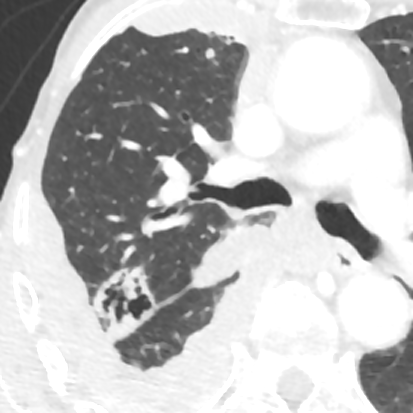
CT of the chest, enlarged axial image, lung window.
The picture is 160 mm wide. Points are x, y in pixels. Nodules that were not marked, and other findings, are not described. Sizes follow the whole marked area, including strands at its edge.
Findings: This slice shows two pulmonary lesions. (1) 30 x 15 mm solid lesion, at (134, 287). (2) Solid lesion, 37 x 16 mm, at (231, 252).
Impression: Two pulmonary lesions, the largest 37 mm on this slice.